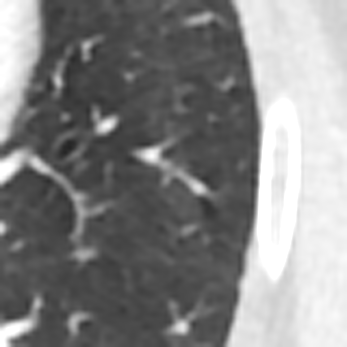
Chest CT, axial slice, magnified, lung window (level -550, width 1400 HU).
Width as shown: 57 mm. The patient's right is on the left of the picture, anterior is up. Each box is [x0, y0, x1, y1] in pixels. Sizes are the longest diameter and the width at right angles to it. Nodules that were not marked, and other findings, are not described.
FINDINGS: There is a lesion in the lung, measuring about 5 x 3 mm. Location on the image: [71, 247, 98, 264].